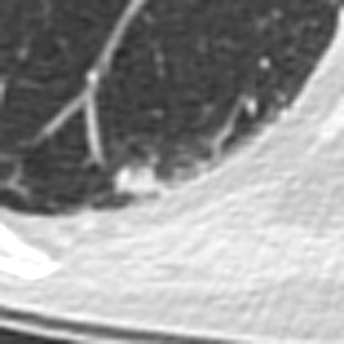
Thoracic CT, series of six enlarged axial images, cranial to caudal, lung window settings.
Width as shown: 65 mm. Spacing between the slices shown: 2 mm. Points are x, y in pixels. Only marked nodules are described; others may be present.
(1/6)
A solid nodule is seen in the lung; it measures about 10 by 7 mm on this slice. It lies at (145, 180).
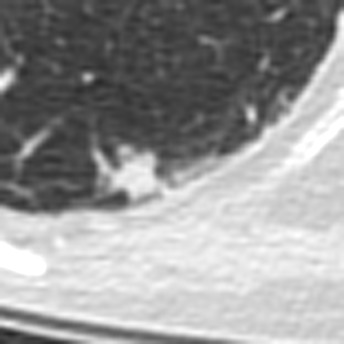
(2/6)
There is a solid nodule in the lung, measuring about 12 by 10 mm.
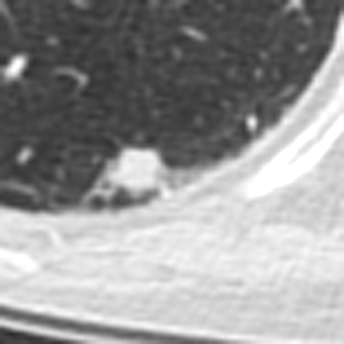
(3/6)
Solid nodule in the lung, about 12 by 9 mm. It is dense throughout, with no ground-glass part.
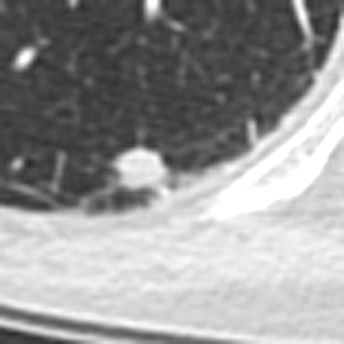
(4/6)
This slice shows a solid nodule of about 11 by 9 mm in the lung.
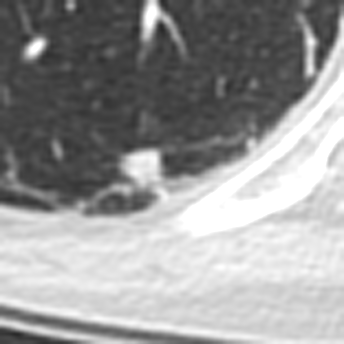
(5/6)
There is a solid nodule in the lung, measuring about 9 mm. Position: (145, 170).
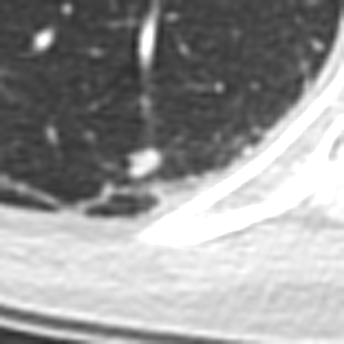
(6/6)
There is a solid nodule in the lung, measuring about 8 by 6 mm. It lies at (145, 163).
Conclusion: Solid nodule in the lung, up to 12 mm on these images.